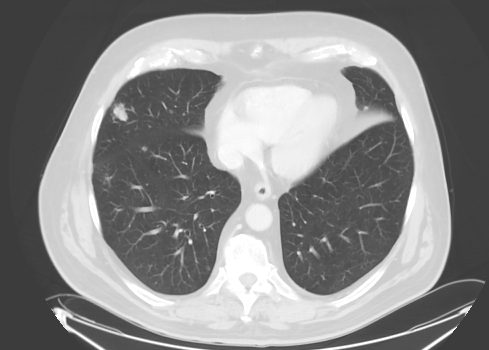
Thoracic CT with intravenous contrast, axial image, lung window settings.
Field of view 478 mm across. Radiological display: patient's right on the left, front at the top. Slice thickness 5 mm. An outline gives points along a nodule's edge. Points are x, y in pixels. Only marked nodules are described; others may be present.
Three nodules are seen on this slice. (1) 2.0 x 1.5 cm nodule in the right lower zone, anterior, close to the pleura, outline 118,102 113,106 112,113 114,114 117,120 124,121 127,117 127,111 125,108 124,103 123,102. (2) Nodule, 0.5 x 0.5 cm, in the right lower zone, at (145, 149). (3) 0.6 x 0.5 cm nodule in the left basal lung, anterior, at (366, 107).